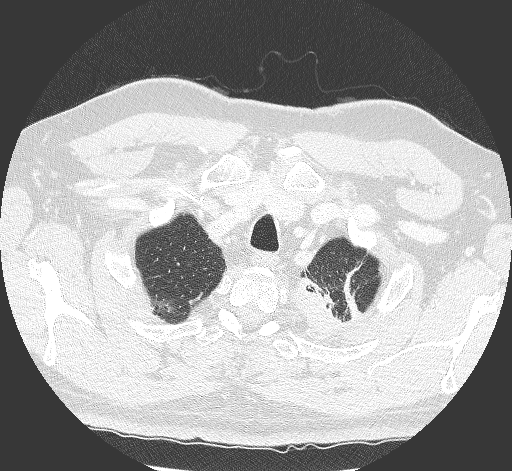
Chest CT with intravenous contrast, four axial slices from top to bottom, lung window settings.
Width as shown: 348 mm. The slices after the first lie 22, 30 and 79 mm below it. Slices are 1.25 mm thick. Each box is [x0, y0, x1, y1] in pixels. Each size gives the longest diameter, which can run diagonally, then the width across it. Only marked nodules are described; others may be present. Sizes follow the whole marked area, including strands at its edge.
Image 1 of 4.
This slice shows a solid mass of about 5.0 x 4.9 cm in the left upper lobe. It is larger on the slices below. Position: [296, 268, 359, 328].
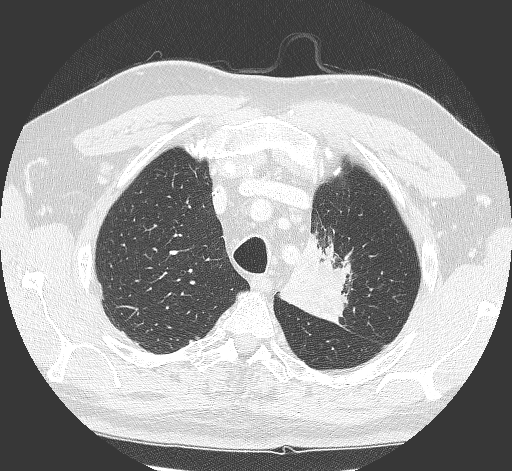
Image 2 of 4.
It measures about 6.3 x 5.1 cm on this slice. It is dense throughout, with no ground-glass part. Location on the image: [280, 235, 349, 324].
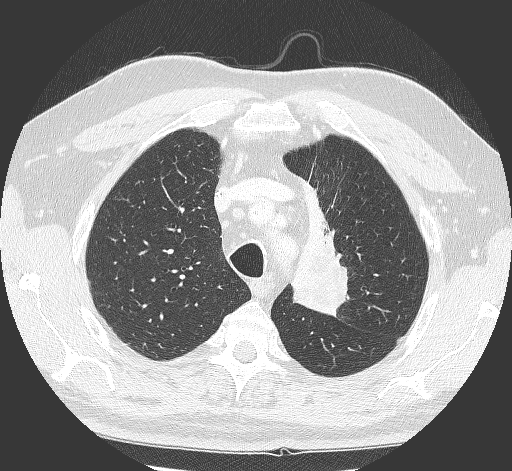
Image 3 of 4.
The mass measures about 9.4 x 3.9 cm here. It is largest on this slice. Its bounding box is [293, 180, 348, 315].
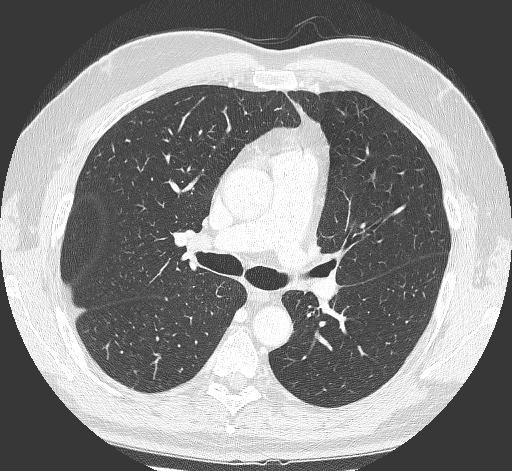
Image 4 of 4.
No nodule is recorded at this level.
Summary: Solid mass in the left upper lobe, up to 9.4 cm on these images.